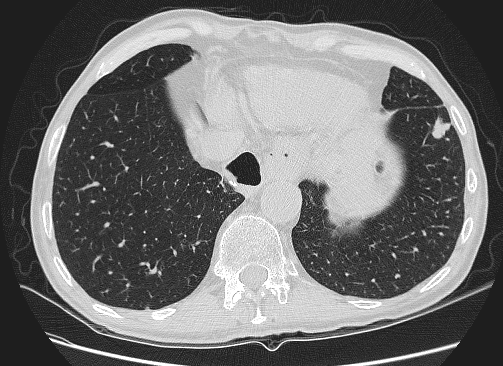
CT of the lungs, an overview slice, then enlarged views.
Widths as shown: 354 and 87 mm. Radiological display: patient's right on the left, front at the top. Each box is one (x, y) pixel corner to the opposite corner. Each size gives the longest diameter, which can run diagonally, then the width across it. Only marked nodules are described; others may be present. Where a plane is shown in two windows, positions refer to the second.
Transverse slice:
This slice shows a solid nodule of about 16 x 14 mm in the lower zone of the left lung, anterior, abutting the pleura. Position: (432, 117) to (451, 139).
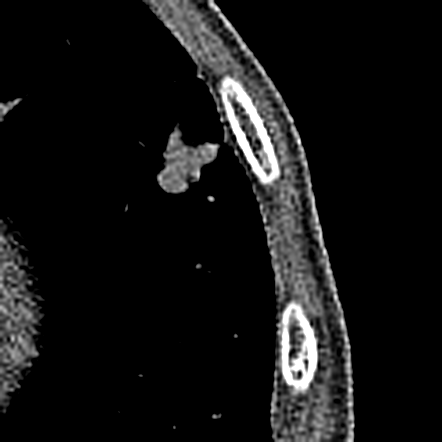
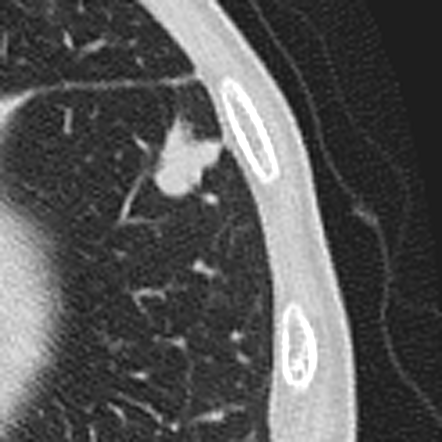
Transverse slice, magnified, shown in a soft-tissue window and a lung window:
There is a solid nodule in the lung, abutting the pleura, measuring about 16 x 14 mm. It lies within (155, 119) to (225, 200).
Summary: Solid nodule in the lower zone of the left lung, up to 16 mm on these images.